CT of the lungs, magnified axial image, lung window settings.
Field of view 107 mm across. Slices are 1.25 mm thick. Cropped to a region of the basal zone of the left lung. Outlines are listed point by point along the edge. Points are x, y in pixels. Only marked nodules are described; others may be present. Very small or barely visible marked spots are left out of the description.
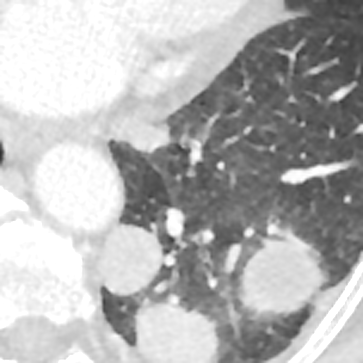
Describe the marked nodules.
At least three nodules are seen on this slice. (1) Solid lung nodule, 22 x 20 mm, in the basal zone of the left lung, outline (123, 224) (108, 232) (100, 248) (98, 282) (111, 293) (132, 295) (154, 280) (161, 266) (161, 246) (154, 234) (146, 229). (2) Solid lung nodule, 12 x 10 mm, in the left lung, outline (129, 135) (129, 144) (134, 149) (149, 154) (168, 147) (170, 140) (165, 129) (149, 122) (138, 125). (3) 24 x 23 mm solid lung nodule in the left lung, outline (268, 239) (246, 268) (244, 300) (260, 317) (264, 314) (292, 314) (302, 309) (321, 285) (319, 268) (300, 249).